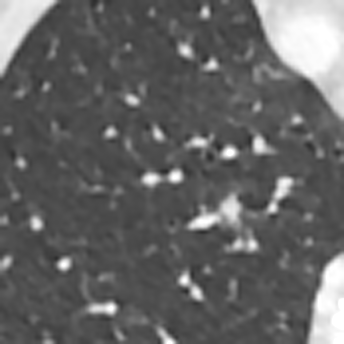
CT of the chest, transverse slice, magnified, lung window settings.
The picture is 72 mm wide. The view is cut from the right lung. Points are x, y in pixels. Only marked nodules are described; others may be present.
On this image: Solid lung nodule in the right lung, about 5 x 3 mm. Location on the image: (231, 203).